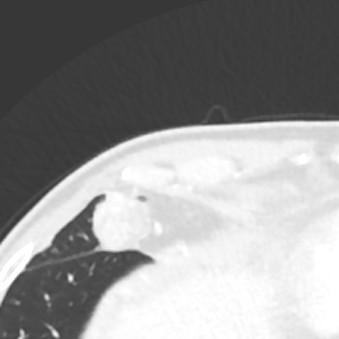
CT of the chest, targeted axial image, lung window.
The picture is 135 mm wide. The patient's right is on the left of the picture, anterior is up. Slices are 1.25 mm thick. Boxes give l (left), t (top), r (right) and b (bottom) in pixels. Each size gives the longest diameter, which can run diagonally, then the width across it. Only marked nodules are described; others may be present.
Description: This slice shows a solid nodule of about 24 x 22 mm in the lung. It is of uniform soft-tissue density and hides the vessels within it. It lies within l=97, t=195, r=150, b=249.
Conclusion: 24 mm solid nodule in the lung.